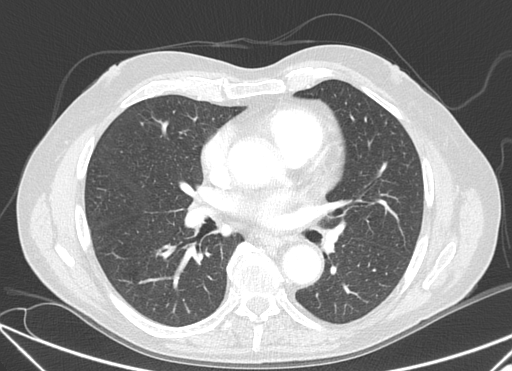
CT of the chest, contrast-enhanced, series of five axial images, cranial to caudal, lung window.
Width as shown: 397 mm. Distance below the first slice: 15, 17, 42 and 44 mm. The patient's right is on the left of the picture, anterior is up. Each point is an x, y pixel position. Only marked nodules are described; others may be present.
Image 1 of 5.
This slice shows a nodule of about 3 mm in the right mid zone, anteriorly, surrounded by aerated lung. Position: (121, 151).
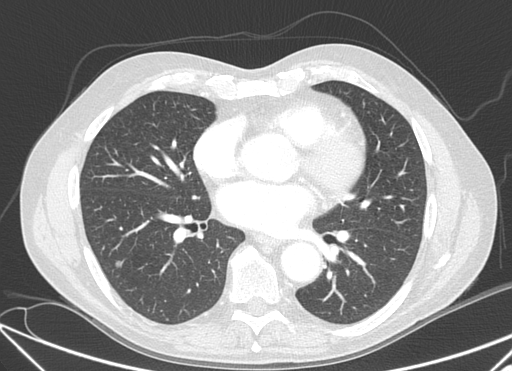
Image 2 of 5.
A solid nodule is seen in the right lung, posteriorly; it measures about 6 mm on this slice. It lies at (117, 264).
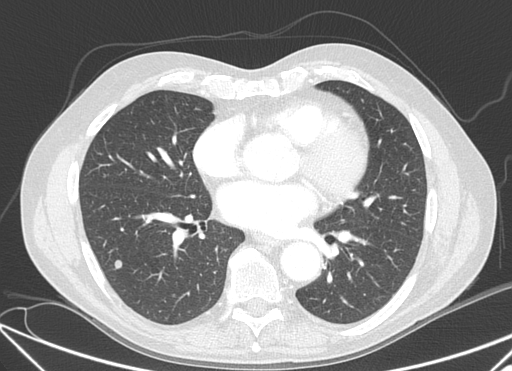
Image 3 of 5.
There is a solid nodule in the right lung, posteriorly, subpleural, measuring about 7 mm. It lies at (118, 264).
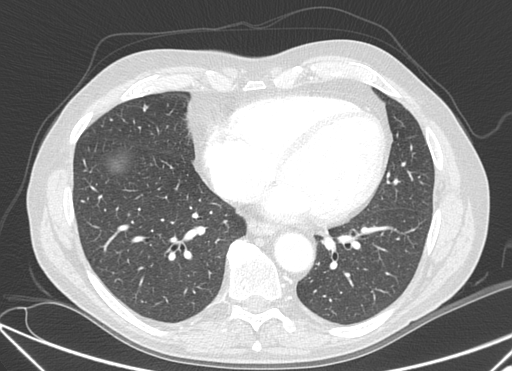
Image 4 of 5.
Nodule in the lower zone of the right lung, about 3 mm. It lies at (129, 215).
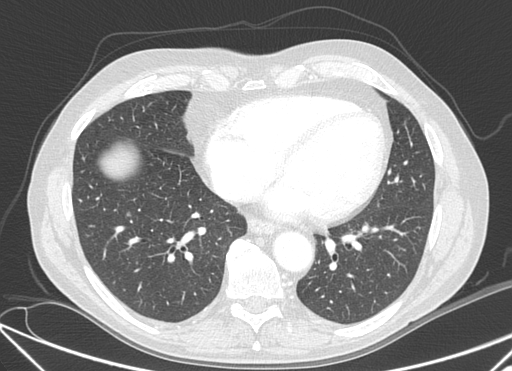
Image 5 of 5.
This slice shows a nodule of about 4 mm in the right lower lung, away from the chest wall. Location on the image: (129, 215).
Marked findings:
Multiple pulmonary nodules in the right lung.